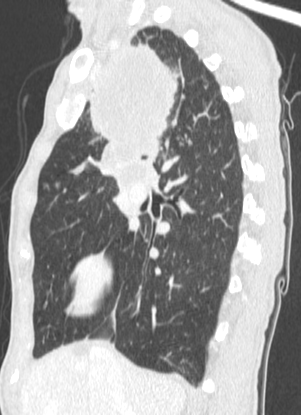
Thoracic CT, contrast-enhanced, sagittal reformatted image, lung window (level -600, width 1600 HU).
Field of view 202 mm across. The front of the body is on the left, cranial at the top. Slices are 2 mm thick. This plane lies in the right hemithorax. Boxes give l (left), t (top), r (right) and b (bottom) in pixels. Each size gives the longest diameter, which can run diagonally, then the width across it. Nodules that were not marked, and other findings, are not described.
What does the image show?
There is a solid mass in the right upper lobe, measuring about 7.6 x 6.2 cm.
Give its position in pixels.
Position: l=91, t=44, r=178, b=156.